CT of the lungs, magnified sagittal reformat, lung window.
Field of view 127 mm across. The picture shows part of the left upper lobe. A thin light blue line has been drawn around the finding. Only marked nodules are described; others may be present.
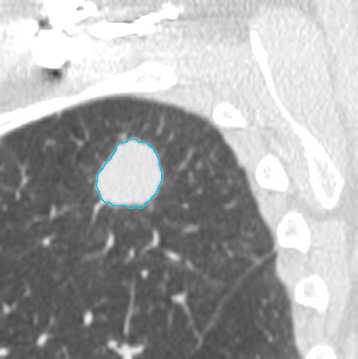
{"findings": "There is a solid mass in the left upper lobe, measuring about 2.5 x 2.0 cm.", "appearance": "It is of uniform soft-tissue density and hides the vessels within it."}